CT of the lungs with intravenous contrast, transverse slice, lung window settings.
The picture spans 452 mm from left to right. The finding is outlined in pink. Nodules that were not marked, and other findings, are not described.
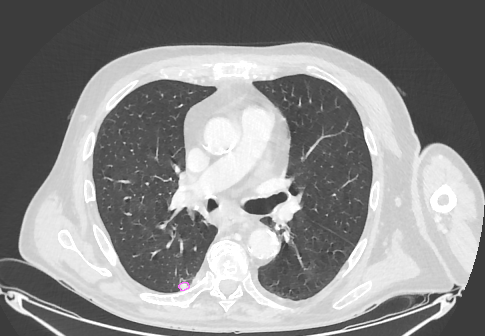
Solid nodule in the right mid zone, posteriorly, about 0.8 x 0.6 cm.